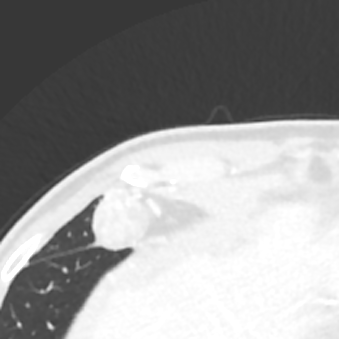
Chest CT, targeted transverse slice, lung window (level -600, width 1500 HU).
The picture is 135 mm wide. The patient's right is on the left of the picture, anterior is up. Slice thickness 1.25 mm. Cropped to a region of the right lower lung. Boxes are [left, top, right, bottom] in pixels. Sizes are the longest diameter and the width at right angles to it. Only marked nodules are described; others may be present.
Solid lung nodule in the lower zone of the right lung, about 24 x 23 mm. Its bounding box is [96, 191, 148, 249].